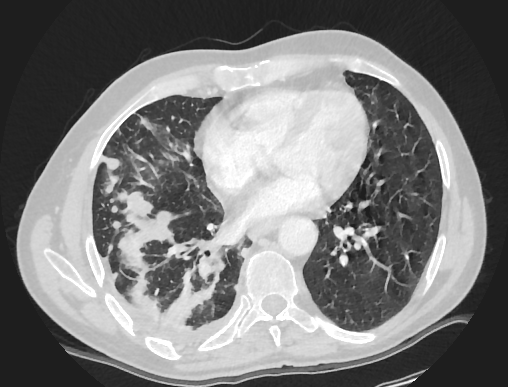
CT of the chest with intravenous contrast, an overview slice, then enlarged views.
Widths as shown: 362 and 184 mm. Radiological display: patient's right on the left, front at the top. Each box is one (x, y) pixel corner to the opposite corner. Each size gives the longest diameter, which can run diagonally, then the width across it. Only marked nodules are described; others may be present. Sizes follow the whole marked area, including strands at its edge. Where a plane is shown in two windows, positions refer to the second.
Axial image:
This slice shows an irregular mass or group of merging nodules of about 59 by 42 mm in the right lower lung. Location on the image: (116, 190) to (174, 268).
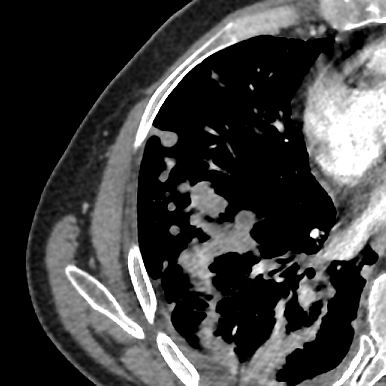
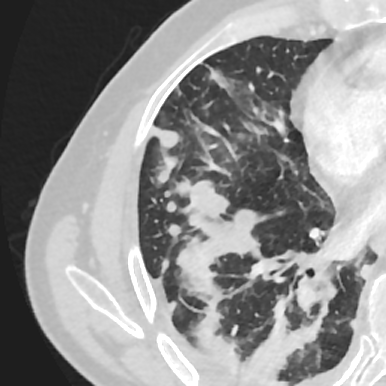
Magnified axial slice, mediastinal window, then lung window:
Irregular mass or group of merging nodules in the right lower zone, about 59 by 42 mm. Its bounding box is (174, 178) to (260, 295).
Conclusion: Lesion in the right lower zone, up to 59 mm on these images.